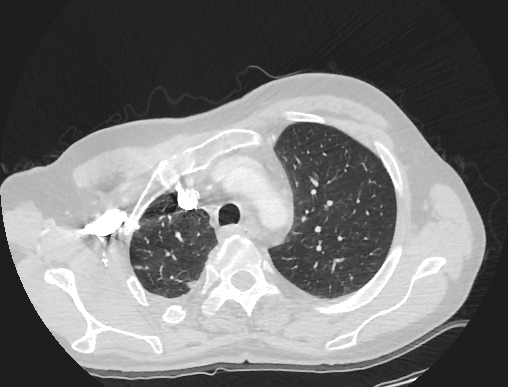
CT of the lungs, contrast-enhanced, axial slice, lung window settings.
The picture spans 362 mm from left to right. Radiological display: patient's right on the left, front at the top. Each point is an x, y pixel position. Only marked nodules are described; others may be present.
FINDINGS: There is a nodule in the right upper lung, posteriorly, measuring about 0.5 x 0.4 cm. It lies at (191, 285).